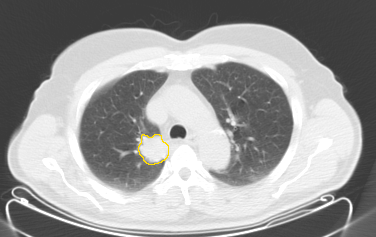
Thoracic CT, axial slice, lung window (level -600, width 1500 HU).
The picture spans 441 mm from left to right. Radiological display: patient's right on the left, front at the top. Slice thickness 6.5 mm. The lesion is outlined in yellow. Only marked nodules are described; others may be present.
There is a solid lung mass in the upper zone of the right lung, against the mediastinum or hilum, measuring about 3.7 x 3.4 cm.